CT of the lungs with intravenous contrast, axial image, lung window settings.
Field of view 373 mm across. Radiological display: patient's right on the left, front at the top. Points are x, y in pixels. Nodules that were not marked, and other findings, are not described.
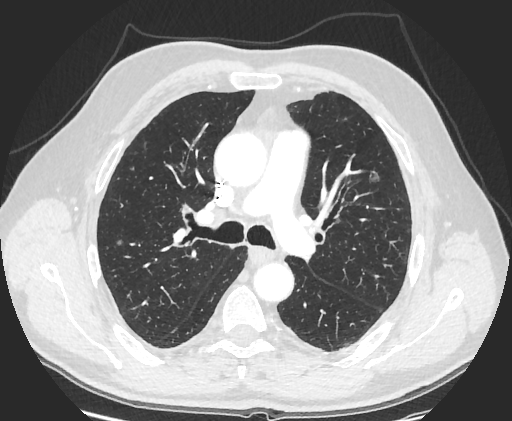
On this image: There is a nodule in the mid zone of the right lung, measuring about 4 mm. It lies at (119, 243).